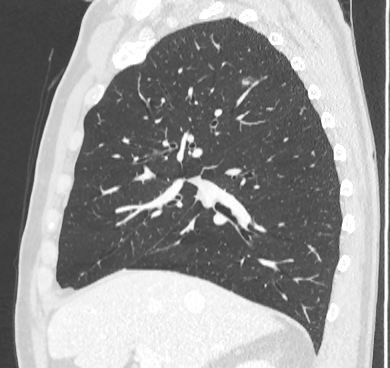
CT of the chest with intravenous contrast, sagittal reformatted image, lung window settings.
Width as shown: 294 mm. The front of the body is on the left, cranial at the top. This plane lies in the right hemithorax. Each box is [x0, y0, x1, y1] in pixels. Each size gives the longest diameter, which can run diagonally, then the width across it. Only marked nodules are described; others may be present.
FINDINGS: There is a part-solid pulmonary nodule in the right upper lung, measuring about 8 by 6 mm. A solid component lies within ground-glass opacity. It lies within [242, 80, 252, 85].